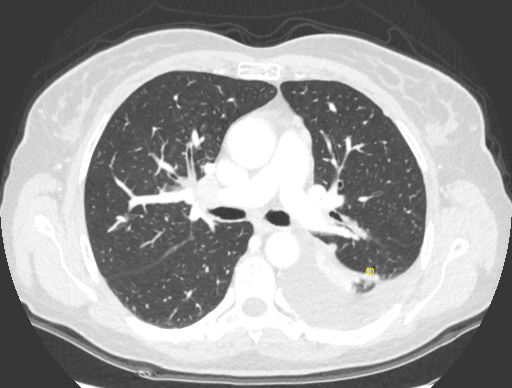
Chest CT, transverse slice, lung window settings.
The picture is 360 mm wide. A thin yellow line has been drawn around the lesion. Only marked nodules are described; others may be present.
FINDINGS: There is a nodule in the left lung, posterior, measuring about 0.4 x 0.3 cm.